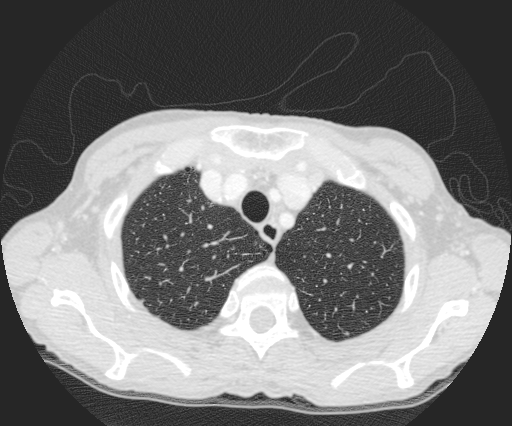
CT of the chest, series of four axial images, cranial to caudal, lung window (level -500, width 1500 HU).
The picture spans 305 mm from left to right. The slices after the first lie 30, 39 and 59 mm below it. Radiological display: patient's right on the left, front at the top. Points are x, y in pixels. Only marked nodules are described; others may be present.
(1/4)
No nodule is recorded at this level.
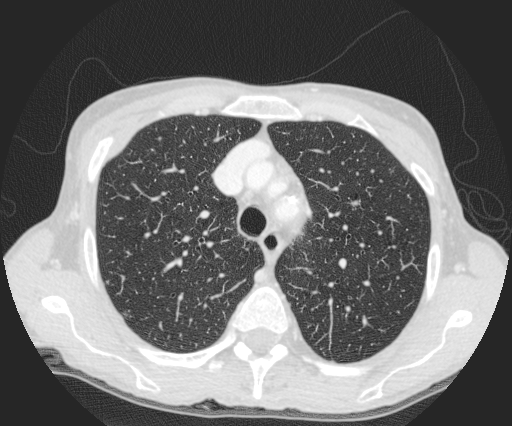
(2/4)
There are two pulmonary nodules on this slice. (1) 3 mm lung nodule in the right upper zone, at (108, 282). (2) 4 mm lung nodule in the right upper lung, posterior, at (125, 314).
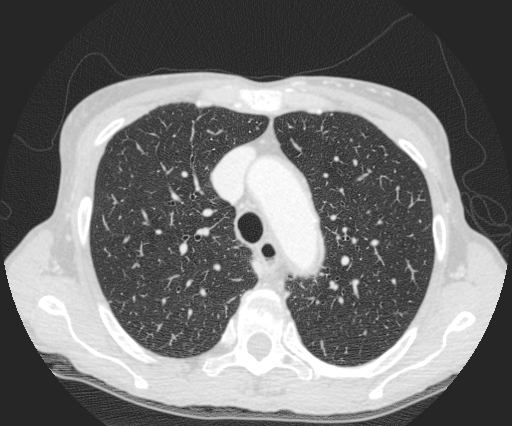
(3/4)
No marked nodule on this slice.
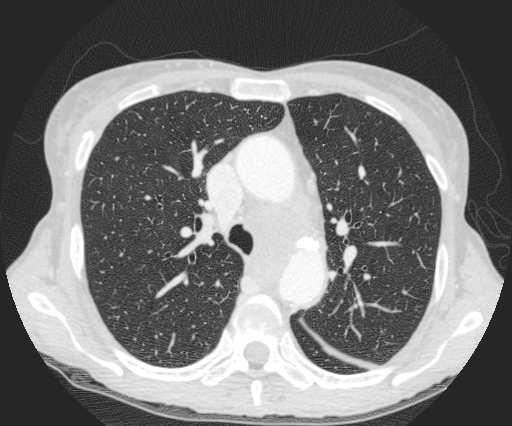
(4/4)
No nodule is recorded at this level.
IMPRESSION: Two nodules are seen on these slices in the right lung.